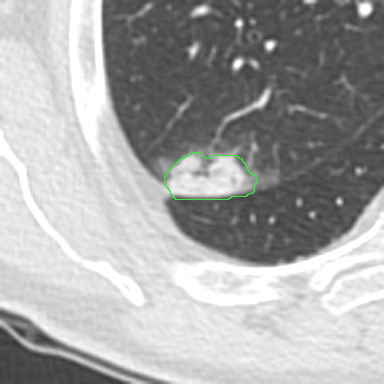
CT of the chest, transverse slice, magnified, lung window.
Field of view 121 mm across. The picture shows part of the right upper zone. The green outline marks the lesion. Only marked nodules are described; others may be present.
- Findings: Lung nodule in the right upper lung, about 2.8 x 1.4 cm.